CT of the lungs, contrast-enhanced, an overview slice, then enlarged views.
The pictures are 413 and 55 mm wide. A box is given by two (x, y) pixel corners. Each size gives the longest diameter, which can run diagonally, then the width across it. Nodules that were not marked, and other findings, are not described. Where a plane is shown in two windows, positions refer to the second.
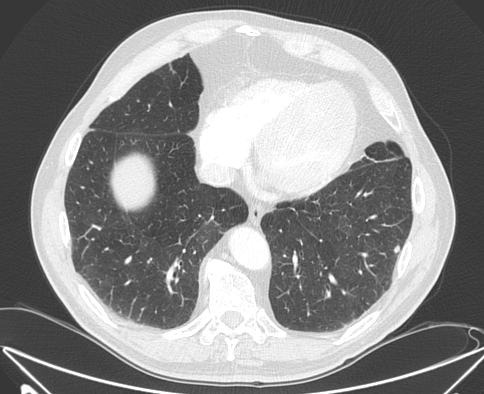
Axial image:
An oval solid nodule is seen in the left basal lung; it measures about 7 by 5 mm on this slice. Its bounding box is (394, 245)-(400, 253).
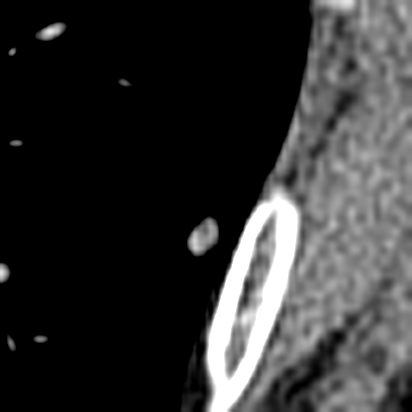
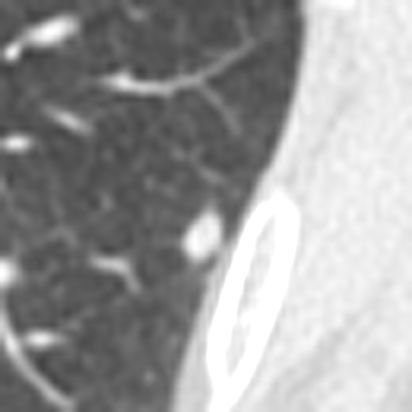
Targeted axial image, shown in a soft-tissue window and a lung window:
It measures about 7 by 5 mm on this slice. Its bounding box is (184, 210)-(227, 265).
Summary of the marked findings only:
Solid nodule in the basal zone of the left lung, up to 7 mm on these images.